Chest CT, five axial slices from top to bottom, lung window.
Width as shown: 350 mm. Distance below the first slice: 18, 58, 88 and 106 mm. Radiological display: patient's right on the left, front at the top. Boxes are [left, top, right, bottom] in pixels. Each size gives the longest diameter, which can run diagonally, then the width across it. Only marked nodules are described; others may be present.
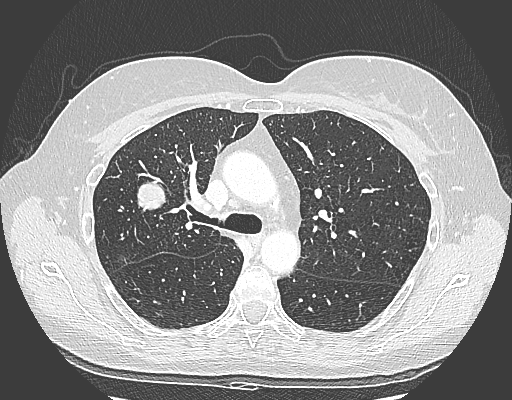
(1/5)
This slice shows a solid mass of about 22 x 21 mm in the right lung. This slice passes near its lower edge. It lies within [137, 183, 166, 210].
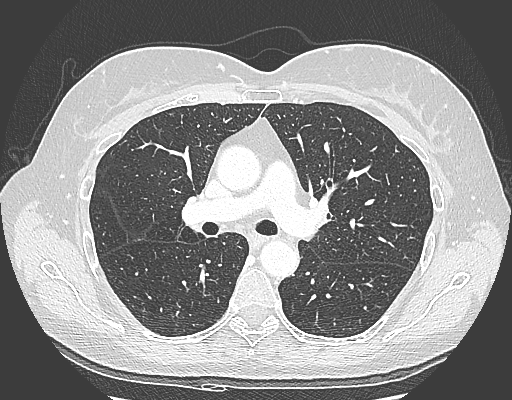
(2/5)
No nodule is recorded at this level.
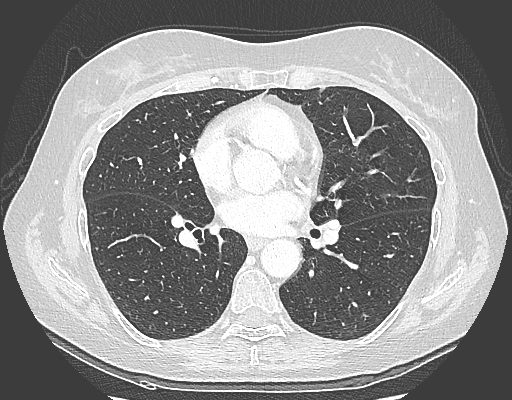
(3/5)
No nodule is recorded at this level.
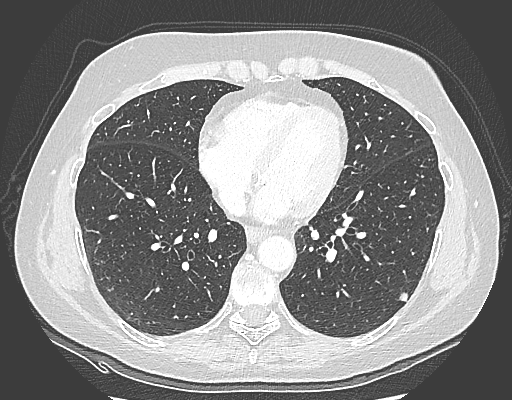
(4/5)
This slice shows a solid pulmonary nodule of about 7 mm in the left lung, posterior, against the costal pleura. Its bounding box is [399, 292, 407, 303].
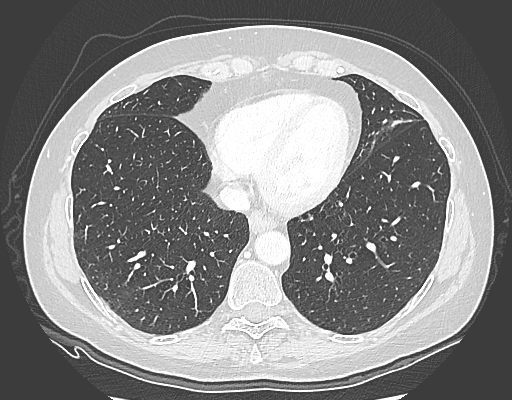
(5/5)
No nodule is marked on this slice.
Conclusion: These slices show two nodules, one in each lung.